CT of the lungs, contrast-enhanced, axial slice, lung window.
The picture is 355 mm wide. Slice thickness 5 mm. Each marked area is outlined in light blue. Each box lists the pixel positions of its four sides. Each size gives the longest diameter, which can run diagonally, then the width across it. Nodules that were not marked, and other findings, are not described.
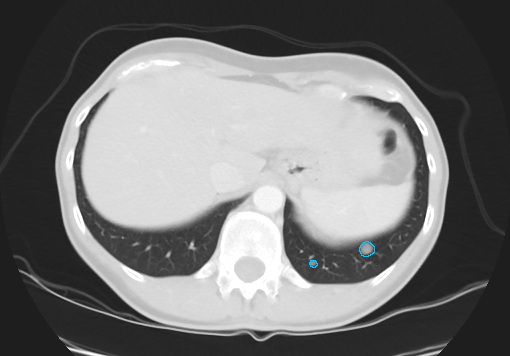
Findings: There are two pulmonary nodules on this slice. (1) Nodule, 4 mm, in the left basal zone, posterior, within left=310, top=261, right=316, bottom=266. (2) Nodule, 10 x 10 mm, in the left basal zone, posteriorly, within left=360, top=242, right=373, bottom=255.
IMPRESSION: Two pulmonary nodules in the left lung, the largest 10 mm on this slice.